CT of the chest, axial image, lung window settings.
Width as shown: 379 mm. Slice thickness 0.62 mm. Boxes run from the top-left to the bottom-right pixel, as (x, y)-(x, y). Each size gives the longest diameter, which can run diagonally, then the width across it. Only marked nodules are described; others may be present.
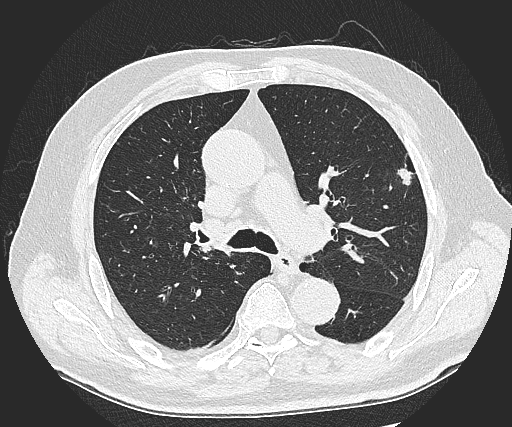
On this image: A solid nodule is seen in the left lung; it measures about 15 x 10 mm on this slice. It is dense throughout, with no ground-glass part. Location on the image: (397, 168)-(411, 186).
IMPRESSION: 15 mm solid nodule in the left lung.